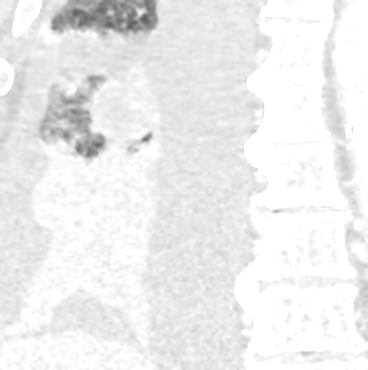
CT of the lungs, coronal reformatted image, magnified, lung window settings.
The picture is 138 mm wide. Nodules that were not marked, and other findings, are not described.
Description: Solid mass in the lung, about 2.8 x 2.3 cm. It is dense throughout, with no ground-glass part.